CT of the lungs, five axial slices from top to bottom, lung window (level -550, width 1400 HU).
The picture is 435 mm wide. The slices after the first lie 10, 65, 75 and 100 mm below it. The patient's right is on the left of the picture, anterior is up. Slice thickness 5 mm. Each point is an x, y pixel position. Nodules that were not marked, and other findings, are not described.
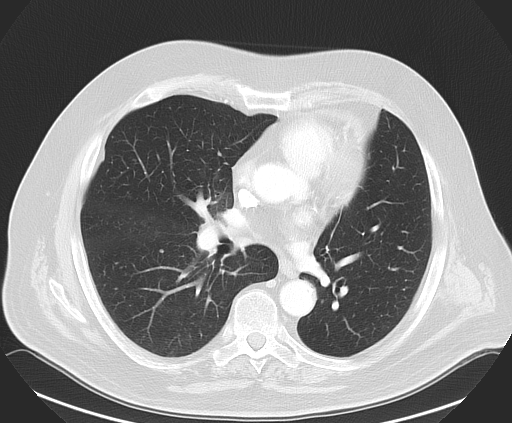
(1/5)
A nodule is seen in the mid zone of the right lung, surrounded by aerated lung; it measures about 5 mm on this slice. It lies at (162, 251).
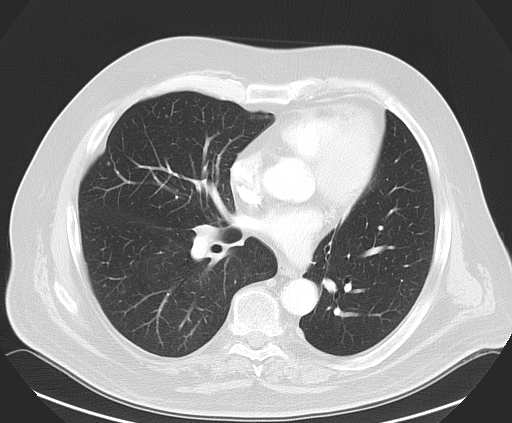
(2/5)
Nodule in the right mid zone, anteriorly, subpleural, about 4 mm. Distance to the pleura is about 8 mm. Position: (108, 163).
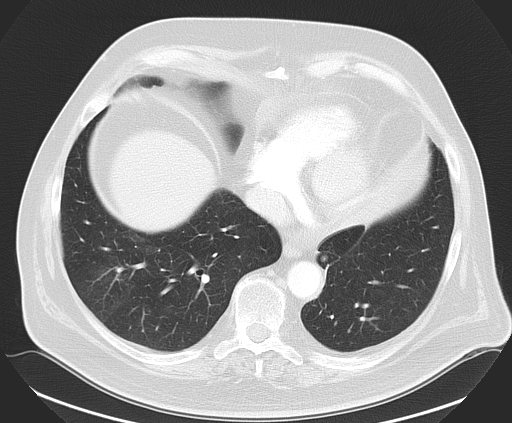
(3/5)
This slice shows a nodule of about 7 mm in the lower zone of the left lung. It lies at (324, 259).
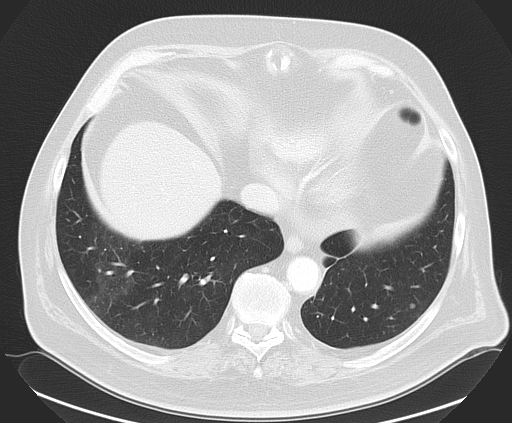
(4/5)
This slice shows a nodule of about 5 mm in the left lower zone, posterior, subpleural. It lies at (412, 306).
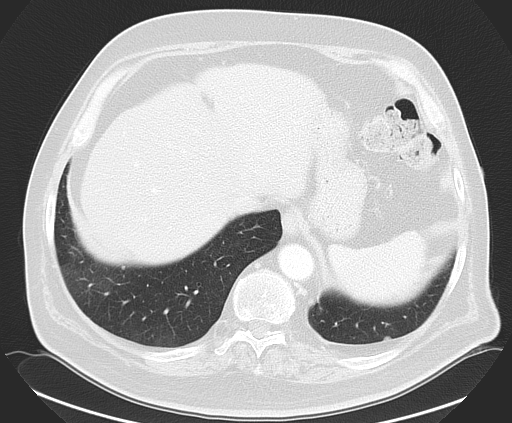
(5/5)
This slice shows a nodule of about 6 by 4 mm in the lower zone of the left lung, posterior, in contact with the chest wall pleura. Position: (386, 338).
Summary: Multiple pulmonary nodules in both lungs.